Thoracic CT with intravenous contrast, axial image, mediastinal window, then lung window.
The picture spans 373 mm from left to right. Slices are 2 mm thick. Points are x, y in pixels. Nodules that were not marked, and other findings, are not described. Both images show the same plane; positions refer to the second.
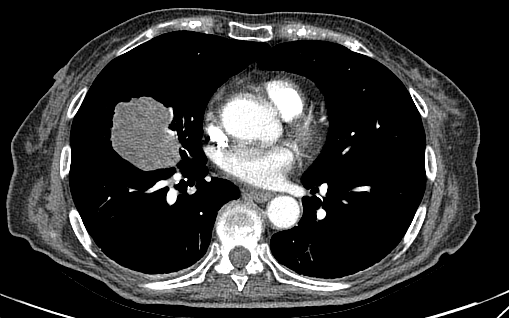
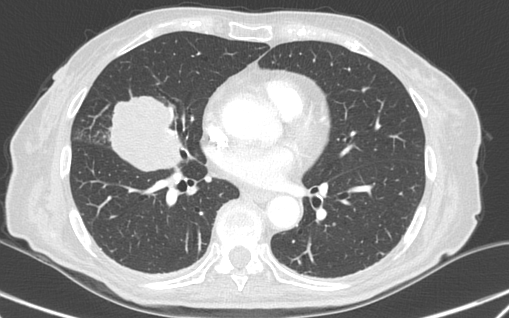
FINDINGS: There is a solid mass in the right lung, measuring about 64 x 52 mm. It is of uniform soft-tissue density and hides the vessels within it. It is of soft-tissue attenuation, about 30 HU. Location on the image: (140, 134).
Summary: Solid mass in the right lung, 64 mm.